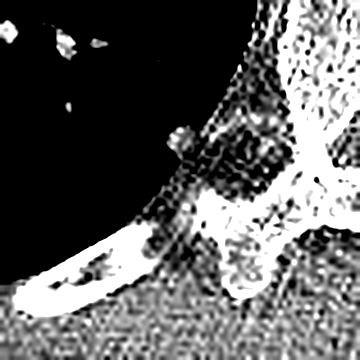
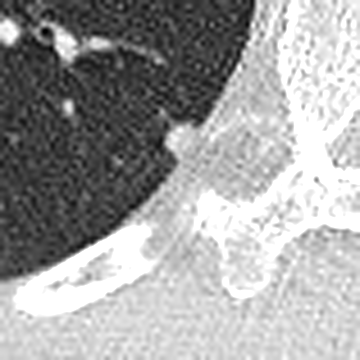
Chest CT, several views of one nodule.
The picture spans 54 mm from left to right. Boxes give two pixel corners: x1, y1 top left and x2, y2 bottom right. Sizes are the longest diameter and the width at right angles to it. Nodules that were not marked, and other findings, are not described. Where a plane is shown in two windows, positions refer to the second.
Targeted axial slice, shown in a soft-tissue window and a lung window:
There is a solid nodule in the lung, measuring about 6 x 4 mm. It is dense throughout, with no ground-glass part. Position: x1=164 y1=123 x2=199 y2=158.
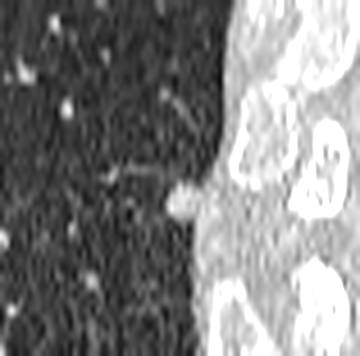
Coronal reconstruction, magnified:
This plane shows a solid nodule of about 7 x 5 mm in the lung. It lies within x1=166 y1=182 x2=198 y2=223.
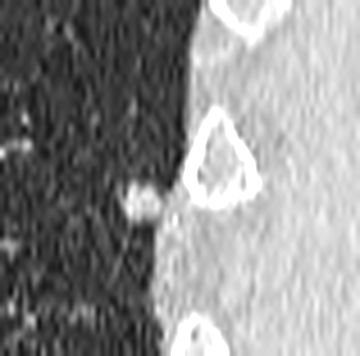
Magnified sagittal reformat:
A solid nodule is seen in the lung; it measures about 7 mm on this plane. It lies within x1=123 y1=182 x2=156 y2=223.
IMPRESSION: Solid nodule in the lung. It measures 6 x 4 mm on its widest slice and 6 mm from top to bottom, volume about 100 mm³.